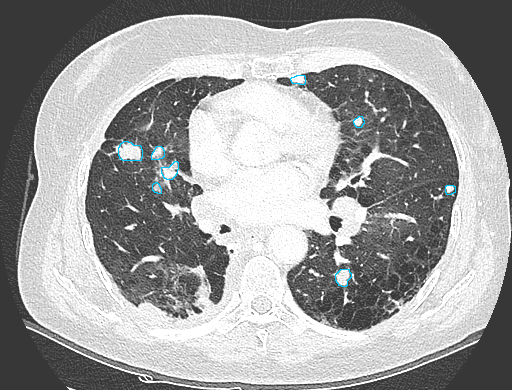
CT of the chest, axial image, lung window (level -600, width 1500 HU).
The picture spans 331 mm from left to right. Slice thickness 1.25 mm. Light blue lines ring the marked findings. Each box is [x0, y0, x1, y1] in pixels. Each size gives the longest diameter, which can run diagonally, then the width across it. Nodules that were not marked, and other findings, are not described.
Description: Eight nodules are seen on this slice. (1) 16 by 14 mm solid lung nodule in the right lung, anterior, within [119, 142, 141, 159]. (2) 7 by 4 mm lung nodule in the right lung, within [153, 183, 160, 192]. (3) Lung nodule, 9 by 7 mm, in the right lung, surrounded by aerated lung, within [152, 147, 163, 158]. (4) 12 by 9 mm lung nodule in the right lung, surrounded by aerated lung, within [162, 162, 177, 178]. (5) 9 by 6 mm lung nodule in the left lung, anterior, within [291, 76, 304, 83]. (6) Lung nodule, 11 by 9 mm, in the left lung, posteriorly, away from the chest wall, within [336, 270, 350, 285]. (7) 6 mm lung nodule in the left lung, anteriorly, surrounded by aerated lung, within [354, 117, 363, 126]. (8) Lung nodule, 6 mm, in the left lung, within [446, 186, 454, 193].
Impression: Multiple pulmonary nodules in both lungs, up to 16 mm here.